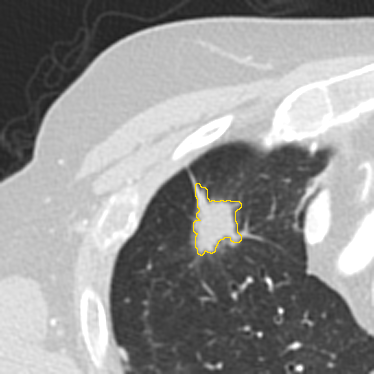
CT of the lungs, magnified axial image, lung window settings.
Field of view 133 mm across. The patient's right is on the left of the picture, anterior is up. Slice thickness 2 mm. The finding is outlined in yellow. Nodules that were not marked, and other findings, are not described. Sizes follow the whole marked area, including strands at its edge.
There is a solid nodule in the lung, close to the pleura, measuring about 24 x 22 mm.